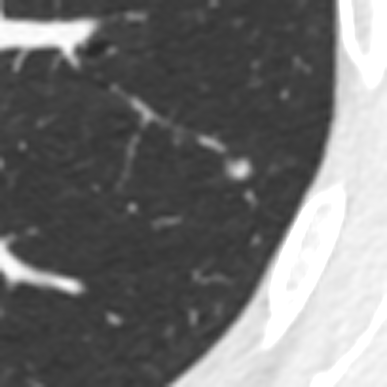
CT of the chest, three enlarged axial slices from top to bottom, lung window.
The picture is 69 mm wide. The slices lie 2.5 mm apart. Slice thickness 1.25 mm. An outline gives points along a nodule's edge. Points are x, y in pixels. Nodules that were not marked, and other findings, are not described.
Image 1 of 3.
A solid nodule is seen in the lung; it measures about 0.5 x 0.5 cm on this slice. This slice passes near its upper edge. Outline: 232,160 228,180 249,180 251,166 242,159.
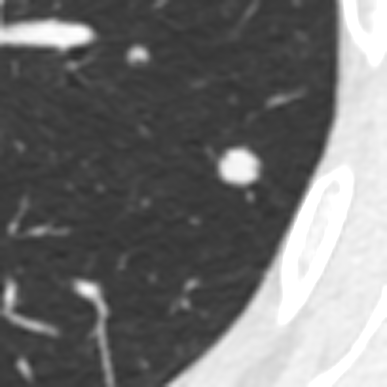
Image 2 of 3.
A solid nodule is seen in the lung, close to the pleura; it measures about 0.8 x 0.6 cm on this slice. It is dense throughout, with no ground-glass part. Its outline runs through 221,160 220,171 229,181 255,185 261,178 261,162 248,152 233,152.
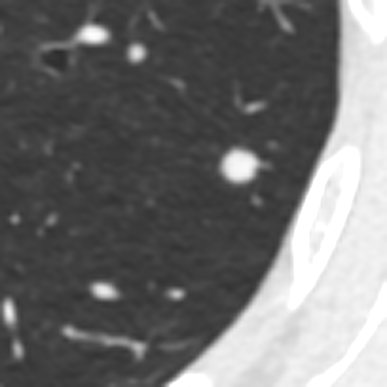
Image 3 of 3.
Solid nodule in the lung, about 0.6 x 0.5 cm. Its edge follows 240,156 229,163 228,180 247,185 257,162.
Conclusion: Solid nodule in the lung, up to 0.8 cm on these images.